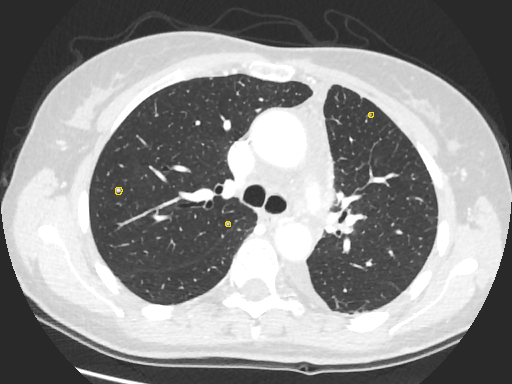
Thoracic CT with intravenous contrast, axial image, lung window.
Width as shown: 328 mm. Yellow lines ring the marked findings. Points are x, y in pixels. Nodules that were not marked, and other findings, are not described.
On this image: Three nodules are seen on this slice. (1) Lung nodule, 4 mm, in the right lung, away from the chest wall, at (118, 190). (2) Lung nodule, 3 mm, in the right lung, away from the chest wall, at (228, 224). (3) 3 mm lung nodule in the left lung, anterior, at (371, 114).
Summary: Three pulmonary nodules in both lungs, the largest 4 mm on this slice.